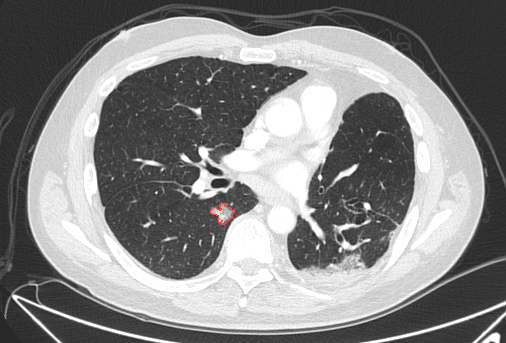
Chest CT, contrast-enhanced, axial image, lung window.
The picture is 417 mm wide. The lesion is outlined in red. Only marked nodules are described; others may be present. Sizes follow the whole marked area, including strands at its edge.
A nodule is seen in the right mid zone; it measures about 1.9 x 1.6 cm on this slice.